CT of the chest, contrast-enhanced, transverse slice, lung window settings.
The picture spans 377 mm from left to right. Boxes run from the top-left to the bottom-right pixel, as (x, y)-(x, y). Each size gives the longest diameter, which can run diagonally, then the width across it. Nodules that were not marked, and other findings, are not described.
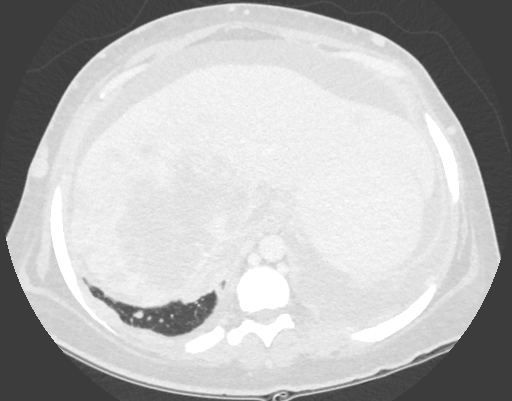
A cluster of touching nodules or irregular nodule is seen in the right basal lung, against the costal pleura; it measures about 1.4 x 0.7 cm on this slice. Position: (128, 311)-(143, 323).